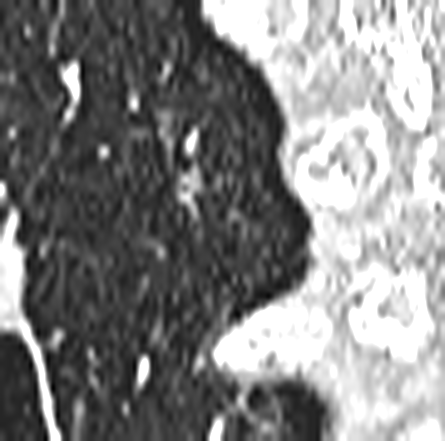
Chest CT, sagittal reformat, magnified, lung window.
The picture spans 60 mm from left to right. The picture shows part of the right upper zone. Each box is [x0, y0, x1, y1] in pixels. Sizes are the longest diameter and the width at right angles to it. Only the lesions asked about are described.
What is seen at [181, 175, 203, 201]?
Nodule in the right upper lung, about 4 mm.